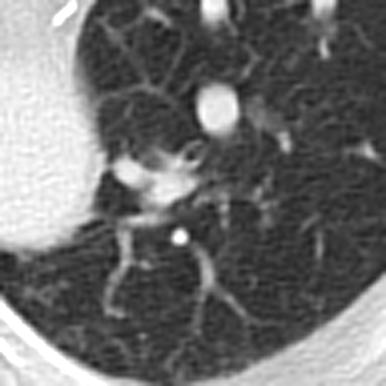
Chest CT, transverse slice, magnified, lung window settings.
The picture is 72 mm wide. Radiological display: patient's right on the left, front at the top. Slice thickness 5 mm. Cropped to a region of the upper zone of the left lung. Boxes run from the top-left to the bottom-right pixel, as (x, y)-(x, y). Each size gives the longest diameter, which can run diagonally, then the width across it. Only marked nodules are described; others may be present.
Description: There is a solid nodule in the left upper zone, measuring about 1.0 x 0.6 cm. Location on the image: (149, 177)-(196, 212).